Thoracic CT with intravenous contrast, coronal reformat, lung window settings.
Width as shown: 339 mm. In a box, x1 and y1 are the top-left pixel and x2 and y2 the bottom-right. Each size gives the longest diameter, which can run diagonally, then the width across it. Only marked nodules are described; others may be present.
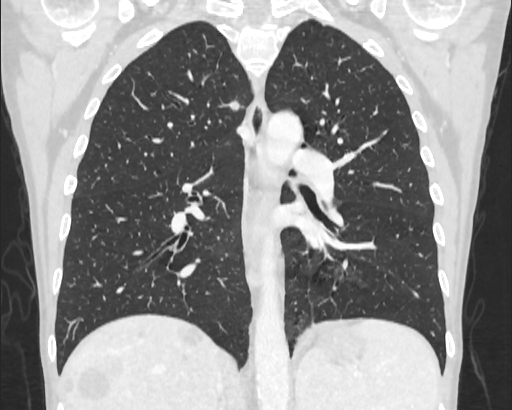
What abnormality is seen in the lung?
There is a solid lung nodule in the right upper lung, measuring about 8 mm.
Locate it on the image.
Position: x1=230 y1=100 x2=239 y2=110.